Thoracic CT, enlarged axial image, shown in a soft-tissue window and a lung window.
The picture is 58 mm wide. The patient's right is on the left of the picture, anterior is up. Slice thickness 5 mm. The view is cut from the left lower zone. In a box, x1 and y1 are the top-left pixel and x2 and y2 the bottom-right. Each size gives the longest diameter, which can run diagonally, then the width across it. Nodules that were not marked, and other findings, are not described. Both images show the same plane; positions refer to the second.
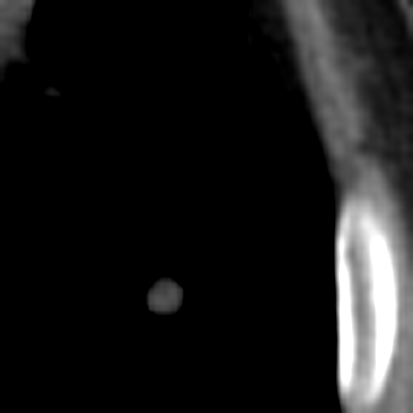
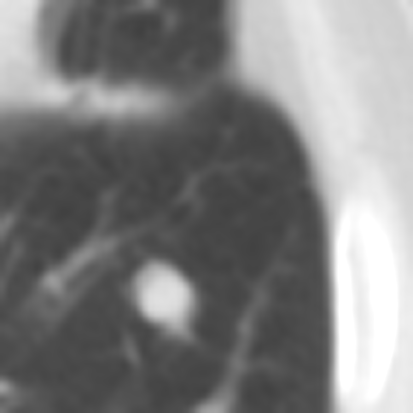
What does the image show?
There is an oval lung nodule in the left lower lung, surrounded by aerated lung, measuring about 1.2 x 0.9 cm.
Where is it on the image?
Its bounding box is x1=134 y1=262 x2=197 y2=336.